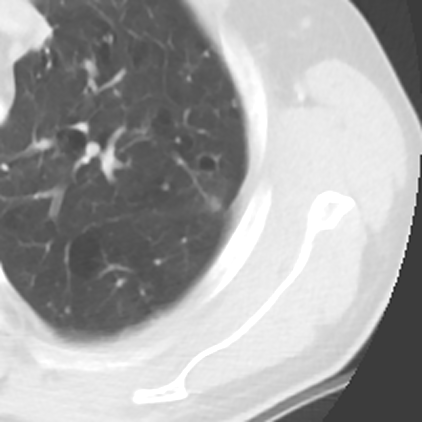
CT of the chest, six enlarged axial slices from top to bottom, lung window settings.
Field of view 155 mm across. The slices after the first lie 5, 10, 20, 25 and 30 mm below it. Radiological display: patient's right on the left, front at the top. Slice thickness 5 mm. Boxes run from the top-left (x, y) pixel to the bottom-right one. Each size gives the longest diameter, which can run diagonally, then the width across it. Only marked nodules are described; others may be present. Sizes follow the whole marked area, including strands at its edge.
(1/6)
This slice shows a solid nodule of about 7 x 5 mm in the lung. Position: (208, 195) to (221, 212).
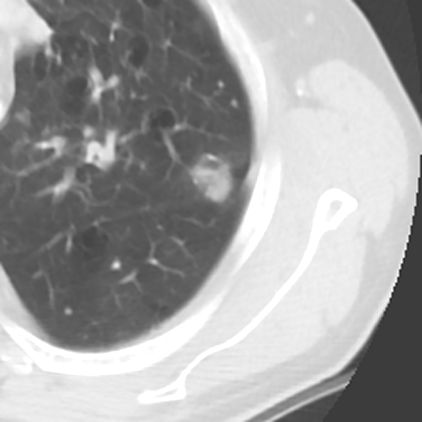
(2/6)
There is a solid nodule in the lung, measuring about 17 x 16 mm. Its bounding box is (191, 161) to (232, 203).
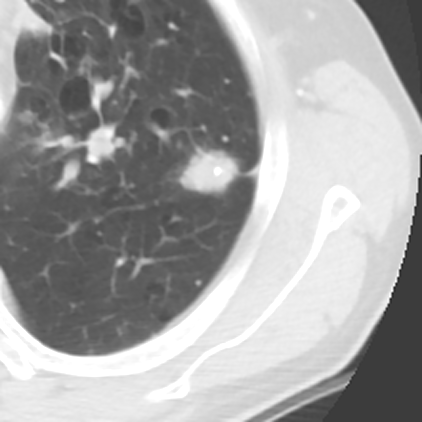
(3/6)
A solid nodule is seen in the lung, subpleural; it measures about 23 x 18 mm on this slice. It is dense throughout, with no ground-glass part. It lies within (181, 149) to (241, 192).
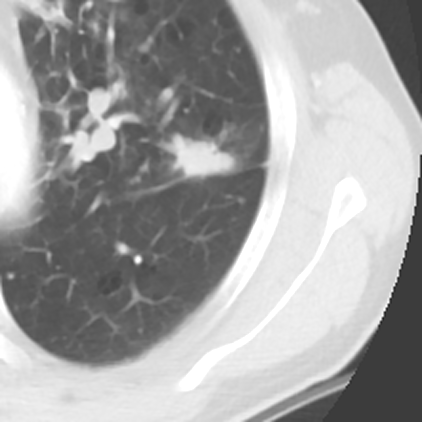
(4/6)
A solid nodule is seen in the lung, subpleural; it measures about 29 x 16 mm on this slice. It lies within (170, 134) to (240, 178).
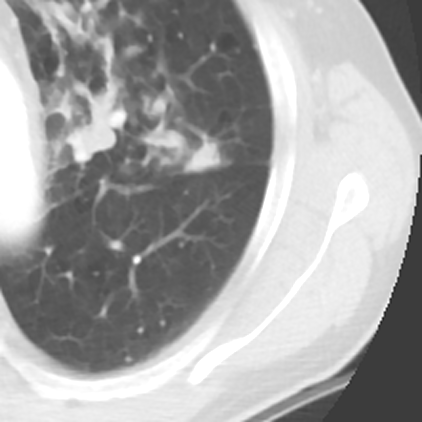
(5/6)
There is a solid nodule in the lung, measuring about 17 x 12 mm. It lies within (183, 132) to (222, 173).
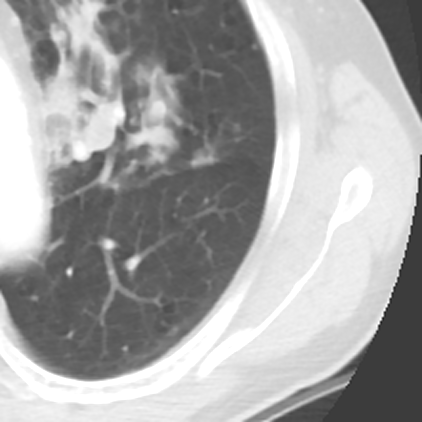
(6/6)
A solid nodule is seen in the lung; it measures about 10 x 9 mm on this slice. Its bounding box is (191, 143) to (218, 165).
Impression: Solid nodule in the lung, up to 29 mm on these images.